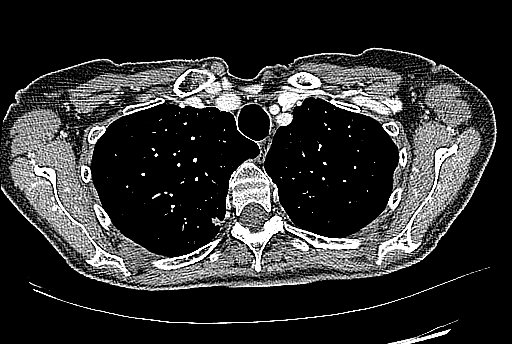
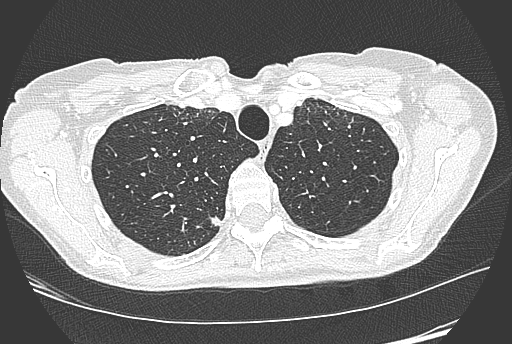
Chest CT, axial slice through the upper lungs, shown in a soft-tissue window and a lung window.
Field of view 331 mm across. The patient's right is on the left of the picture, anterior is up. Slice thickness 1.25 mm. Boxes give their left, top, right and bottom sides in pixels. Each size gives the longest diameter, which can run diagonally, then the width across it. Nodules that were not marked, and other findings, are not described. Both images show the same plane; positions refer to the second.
There is a solid lung nodule in the right upper zone, posteriorly, measuring about 8 by 6 mm. It is of uniform soft-tissue density and hides the vessels within it. Its bounding box is left=212, top=216, right=221, bottom=226.